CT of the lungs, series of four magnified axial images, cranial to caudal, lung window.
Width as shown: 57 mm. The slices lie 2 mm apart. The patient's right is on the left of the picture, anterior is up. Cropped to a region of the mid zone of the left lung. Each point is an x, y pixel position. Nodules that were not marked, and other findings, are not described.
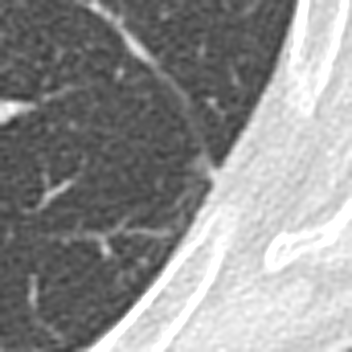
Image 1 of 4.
There is a solid nodule in the left mid zone, measuring about 4 mm. This slice passes near its upper edge. Location on the image: (202, 167).
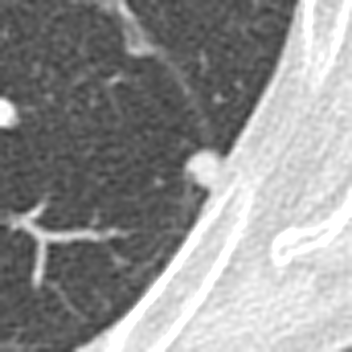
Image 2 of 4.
A solid nodule is seen in the left mid lung, in contact with the chest wall pleura; it measures about 7 mm on this slice. It is of uniform soft-tissue density and hides the vessels within it. It lies at (205, 167).
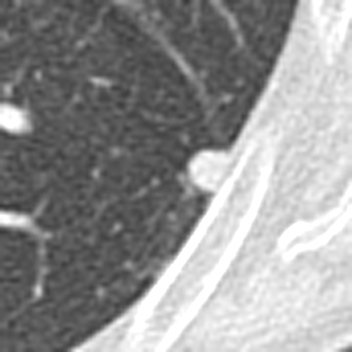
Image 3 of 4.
A solid nodule is seen in the left mid lung, abutting the pleura; it measures about 7 mm on this slice. Position: (207, 170).
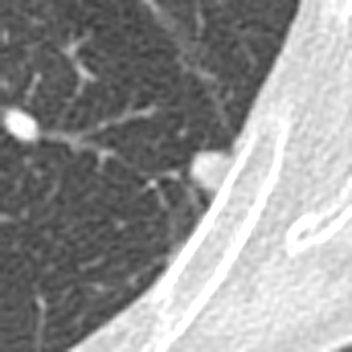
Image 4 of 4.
This slice shows a solid nodule of about 8 x 6 mm in the left mid lung, abutting the pleura. Position: (208, 172).
IMPRESSION: Solid nodule in the left mid lung. It has a volume of about 220 mm³ and a craniocaudal extent of 8 mm.